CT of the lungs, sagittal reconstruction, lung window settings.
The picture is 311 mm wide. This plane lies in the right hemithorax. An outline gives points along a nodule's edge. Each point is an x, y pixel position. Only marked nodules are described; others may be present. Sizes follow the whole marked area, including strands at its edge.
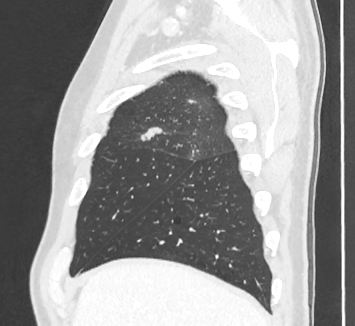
Findings: Irregular solid nodule in the right lung, about 1.9 x 0.8 cm. Outline: 161,129 158,129 157,127 154,127 153,129 149,130 144,136 142,136 142,139 150,139 150,137 152,135 154,135 155,132 161,132.
IMPRESSION: Solid nodule in the right lung, 1.9 cm.